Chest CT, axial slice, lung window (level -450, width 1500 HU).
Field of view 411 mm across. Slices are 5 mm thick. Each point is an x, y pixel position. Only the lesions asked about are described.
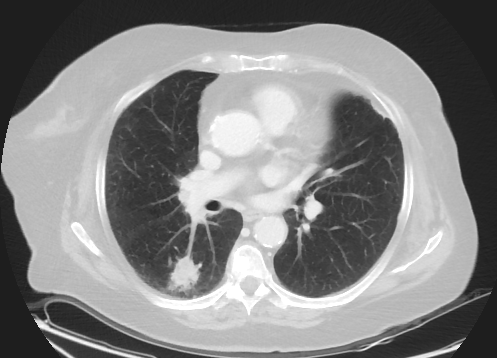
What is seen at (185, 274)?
Solid mass in the right mid lung, posterior, about 35 x 28 mm.